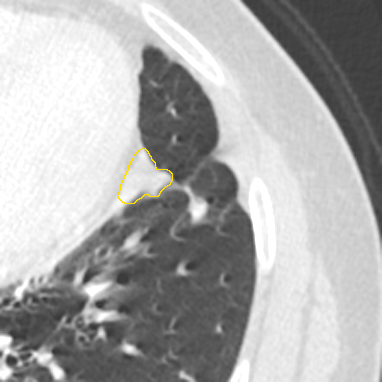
CT of the lungs, targeted axial image, lung window (level -600, width 1600 HU).
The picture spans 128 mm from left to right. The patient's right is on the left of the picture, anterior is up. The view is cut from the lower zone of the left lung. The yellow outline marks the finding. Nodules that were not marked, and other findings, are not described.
Description: This slice shows a solid lesion of about 1.9 x 1.6 cm in the left lower lung.